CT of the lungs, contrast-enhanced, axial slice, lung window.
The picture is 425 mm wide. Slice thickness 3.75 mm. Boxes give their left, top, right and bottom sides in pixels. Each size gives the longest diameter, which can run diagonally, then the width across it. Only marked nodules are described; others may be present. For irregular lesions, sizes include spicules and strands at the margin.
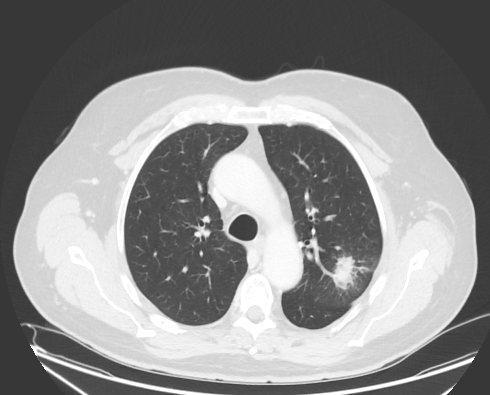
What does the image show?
This slice shows a solid mass of about 25 by 16 mm in the left upper lung.
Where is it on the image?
It lies within left=332, top=258, right=352, bottom=283.